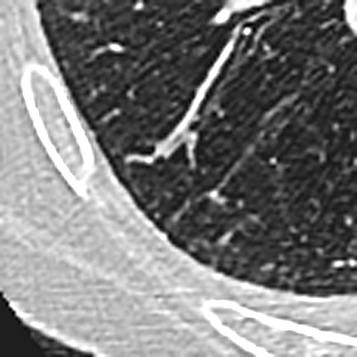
Chest CT, series of three magnified axial images, cranial to caudal, lung window.
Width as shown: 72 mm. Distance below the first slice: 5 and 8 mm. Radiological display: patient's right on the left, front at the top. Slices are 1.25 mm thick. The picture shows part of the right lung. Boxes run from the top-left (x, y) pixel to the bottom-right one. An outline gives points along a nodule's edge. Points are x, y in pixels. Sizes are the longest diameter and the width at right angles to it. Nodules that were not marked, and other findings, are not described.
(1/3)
Solid nodule in the right lung, about 4 by 2 mm. This slice passes near its upper edge. It lies within (211, 192) to (228, 204).
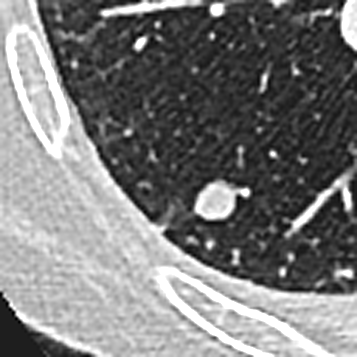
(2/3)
About 10 by 8 mm here. It is of uniform soft-tissue density and hides the vessels within it. Outline: 238,188 227,180 208,184 199,197 197,214 203,219 228,219 235,212.
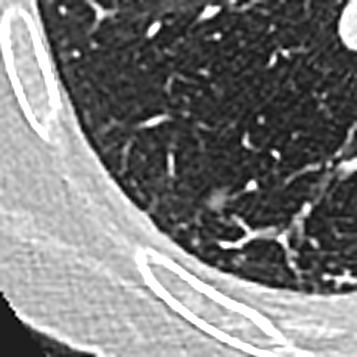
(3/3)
The nodule measures about 7 mm here. It is larger on the slices above. Outline: 216,186 208,191 203,204 209,213 224,216 232,191.
IMPRESSION: Solid nodule in the right lung. It measures 10 by 8 mm on its widest slice and 9 mm from top to bottom, volume about 370 mm³.